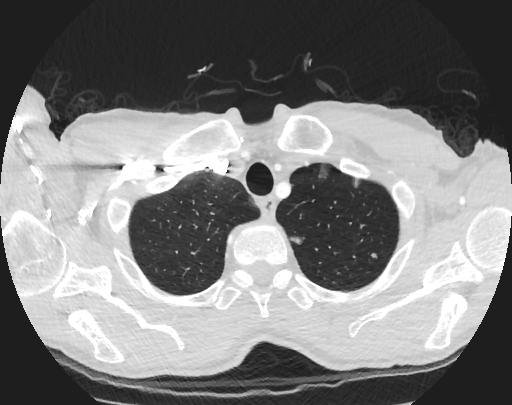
CT of the lungs with intravenous contrast, axial slice, lung window settings.
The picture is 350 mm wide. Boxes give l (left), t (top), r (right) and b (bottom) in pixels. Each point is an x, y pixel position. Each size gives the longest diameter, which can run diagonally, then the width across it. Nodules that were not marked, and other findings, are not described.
Description: Three nodules are seen on this slice. (1) Nodule, 0.9 x 0.6 cm, in the left apical zone, within l=290, t=237, r=303, b=244. (2) 0.6 x 0.5 cm nodule in the apical zone of the left lung, anterior, peripheral, at (357, 182). (3) Nodule, 0.5 x 0.3 cm, in the left apical zone, posterior, peripheral, within l=371, t=253, r=377, b=258.
Summary: Multiple pulmonary nodules in the left lung, up to 0.9 cm here.